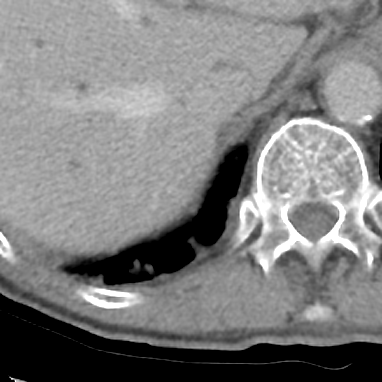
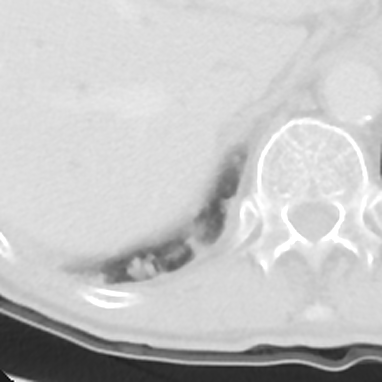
CT of the lungs, axial slice, magnified, mediastinal window, then lung window.
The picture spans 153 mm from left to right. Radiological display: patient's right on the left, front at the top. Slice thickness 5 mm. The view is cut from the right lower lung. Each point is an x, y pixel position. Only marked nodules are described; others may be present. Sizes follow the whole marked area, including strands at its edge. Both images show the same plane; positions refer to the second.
At least two lesions are seen on this slice. (1) 4.0 x 1.2 cm elongated opacity in the lower zone of the right lung, at (150, 267). (2) 1.2 x 0.6 cm nodule in the right lung, at (227, 207).